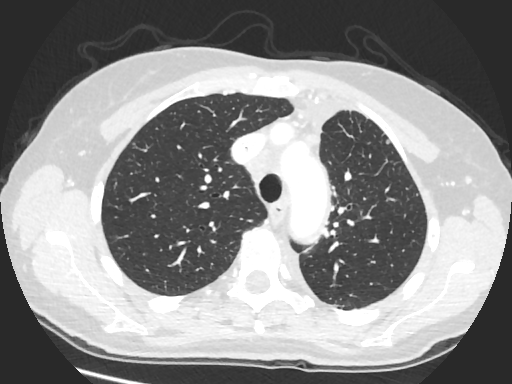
Chest CT with intravenous contrast, axial slice, lung window settings.
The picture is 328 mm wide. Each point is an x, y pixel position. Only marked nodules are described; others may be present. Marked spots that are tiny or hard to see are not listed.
This slice shows at least two nodules. (1) Nodule, 0.4 x 0.3 cm, in the upper zone of the left lung, anteriorly, against the costal pleura, at (387, 141). (2) Nodule, 0.3 x 0.2 cm, in the left upper zone, abutting the pleura, at (417, 195).